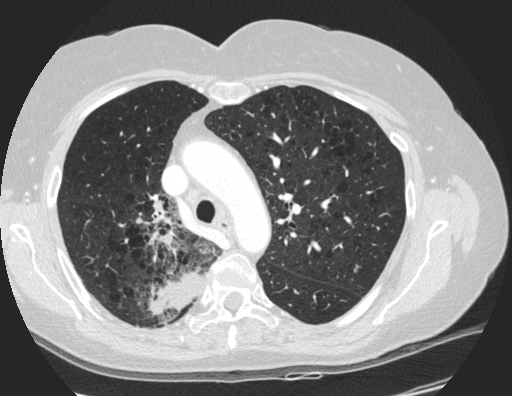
Thoracic CT, transverse slice, lung window (level -500, width 1500 HU).
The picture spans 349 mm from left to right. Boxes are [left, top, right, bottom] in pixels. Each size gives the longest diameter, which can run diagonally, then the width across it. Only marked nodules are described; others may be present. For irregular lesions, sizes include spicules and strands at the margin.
Description: Solid mass in the right lung, posterior, about 4.4 x 2.2 cm. It is larger on the slices below. Its bounding box is [151, 273, 205, 315].